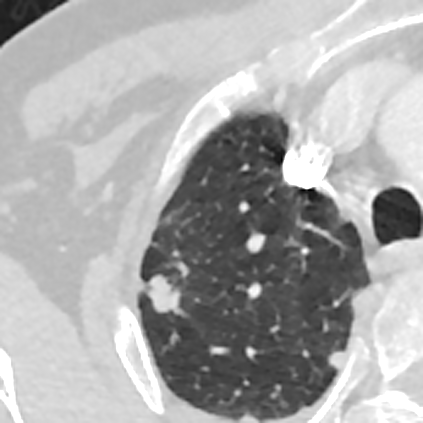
Thoracic CT, targeted transverse slice, lung window (level -450, width 1500 HU).
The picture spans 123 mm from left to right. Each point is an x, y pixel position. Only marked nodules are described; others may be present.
FINDINGS: This slice shows two pulmonary nodules. (1) 13 x 9 mm solid nodule, at (165, 298). (2) 6 mm nodule, against the mediastinum or hilum, at (336, 359).
Conclusion: Multiple pulmonary nodules, up to 13 mm here.